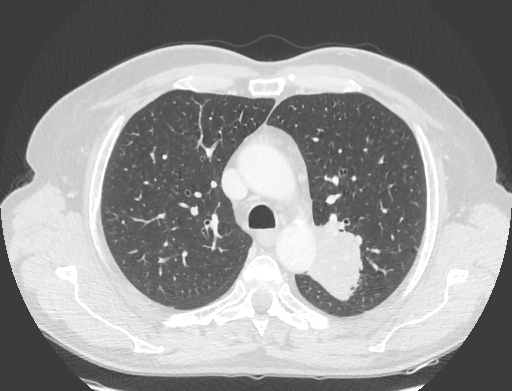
Thoracic CT with intravenous contrast, an overview slice, then enlarged views.
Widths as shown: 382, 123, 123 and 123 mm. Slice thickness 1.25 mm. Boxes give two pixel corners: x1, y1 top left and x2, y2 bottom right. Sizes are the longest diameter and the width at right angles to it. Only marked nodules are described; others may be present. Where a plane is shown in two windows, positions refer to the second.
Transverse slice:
There is a solid mass in the left upper zone, posteriorly, against the mediastinum or hilum, measuring about 6.2 x 4.1 cm. Its bounding box is x1=308 y1=219 x2=360 y2=301.
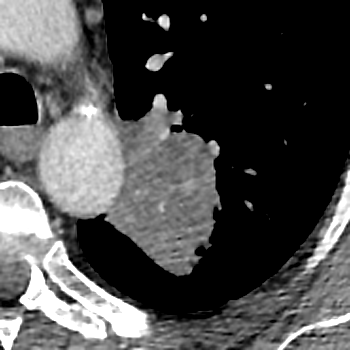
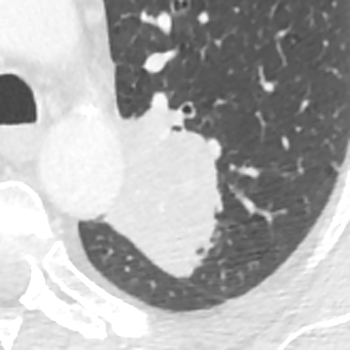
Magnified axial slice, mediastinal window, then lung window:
The mass measures about 6.2 x 4.1 cm here. It is of soft-tissue attenuation, about 40 HU. It lies within x1=106 y1=104 x2=217 y2=279.
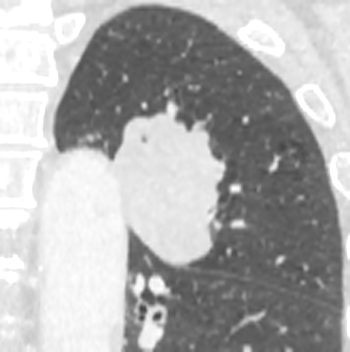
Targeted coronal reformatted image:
About 5.4 x 3.9 cm here. Position: x1=116 y1=117 x2=223 y2=262.
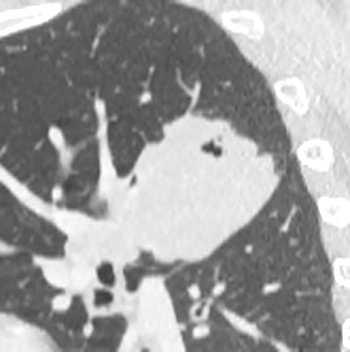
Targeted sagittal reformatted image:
It measures about 7.2 x 4.9 cm on this plane. Its bounding box is x1=82 y1=117 x2=276 y2=262.
IMPRESSION: Solid mass in the left upper zone. It has a volume of about 56 mL and a craniocaudal extent of 52 mm.